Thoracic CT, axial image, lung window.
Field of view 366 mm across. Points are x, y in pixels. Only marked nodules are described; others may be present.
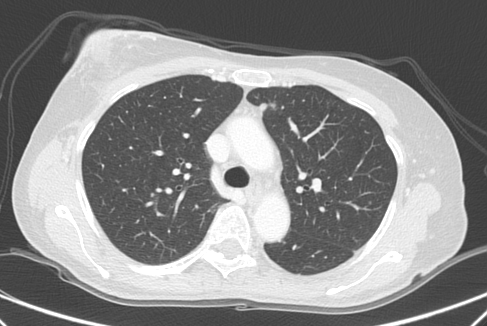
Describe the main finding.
There is a pulmonary nodule in the upper zone of the left lung, anteriorly, measuring about 7 x 4 mm. This slice passes near its lower edge.
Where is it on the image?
Location on the image: (274, 106).